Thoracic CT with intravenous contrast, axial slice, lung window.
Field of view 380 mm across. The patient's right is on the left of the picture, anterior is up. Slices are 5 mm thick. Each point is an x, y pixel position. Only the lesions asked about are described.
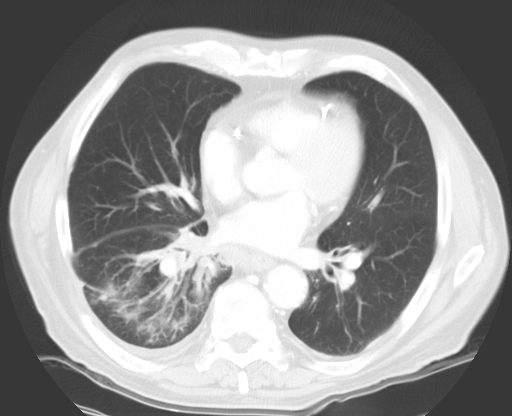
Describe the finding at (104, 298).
Solid nodule in the right lower lobe, posterior, about 6 mm.